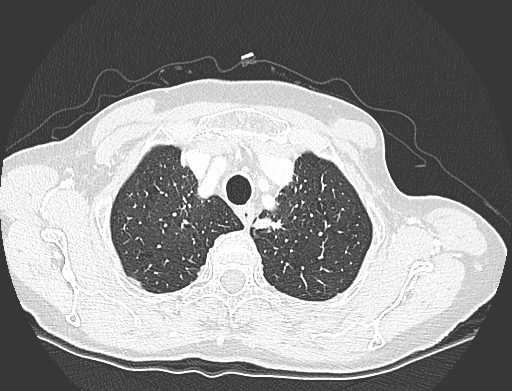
Chest CT, transverse slice, lung window (level -600, width 1500 HU).
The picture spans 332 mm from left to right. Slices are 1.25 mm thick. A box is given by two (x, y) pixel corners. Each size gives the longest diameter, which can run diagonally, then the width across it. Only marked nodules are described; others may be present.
FINDINGS: Solid pulmonary nodule in the left upper lung, about 13 by 7 mm. Its bounding box is (253, 219)-(272, 229).